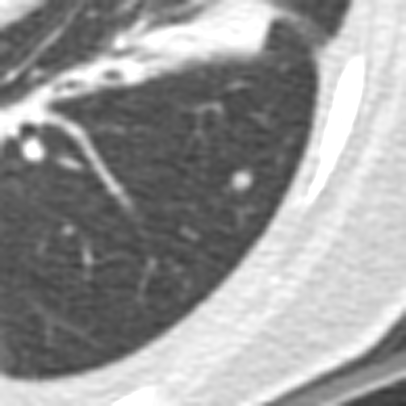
Thoracic CT, enlarged axial image, lung window.
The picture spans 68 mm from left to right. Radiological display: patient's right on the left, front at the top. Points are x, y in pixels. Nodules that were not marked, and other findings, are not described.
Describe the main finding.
Nodule in the lung, about 0.3 x 0.3 cm.
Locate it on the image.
Location on the image: (242, 181).